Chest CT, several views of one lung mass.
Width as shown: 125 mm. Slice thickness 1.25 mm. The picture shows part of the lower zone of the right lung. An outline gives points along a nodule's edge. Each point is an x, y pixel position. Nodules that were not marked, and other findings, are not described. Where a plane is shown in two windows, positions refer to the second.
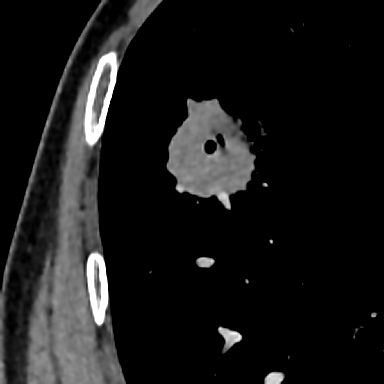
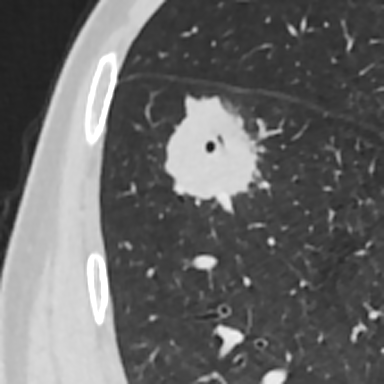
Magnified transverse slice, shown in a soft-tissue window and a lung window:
There is a solid lung mass in the right lower zone, surrounded by aerated lung, measuring about 4.2 x 3.3 cm. A small air space lies inside it, an air bronchogram or a cavity. Its outline runs through 186,94 184,116 164,164 173,179 171,190 185,199 216,201 234,215 233,199 260,176 258,156 265,149 234,102.
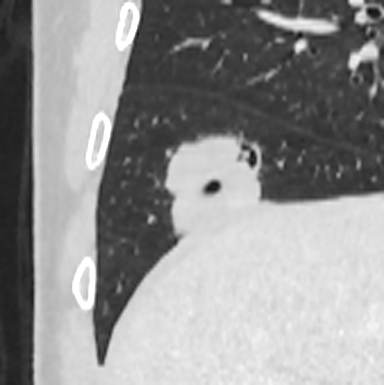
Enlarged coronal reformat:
At this level it is about 4.0 x 3.3 cm. Its outline runs through 241,135 208,135 185,142 168,162 165,188 173,200 171,218 182,241 231,211 259,205 263,193 258,177 260,167 249,163 252,147.
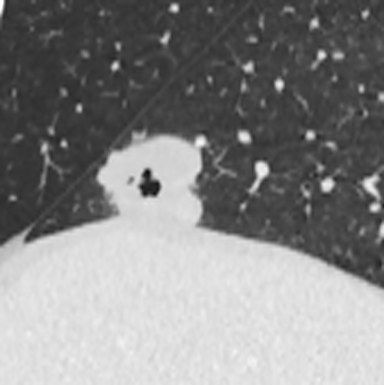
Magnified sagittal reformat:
It measures about 3.8 x 3.2 cm on this plane. Outline: 98,167 101,199 121,215 193,226 203,218 206,204 198,179 205,158 200,143 182,135 135,135 123,150 111,150.
Conclusion: Solid lung mass in the right lower zone. It is 4.2 x 3.3 cm at its widest and spans 35 mm craniocaudally.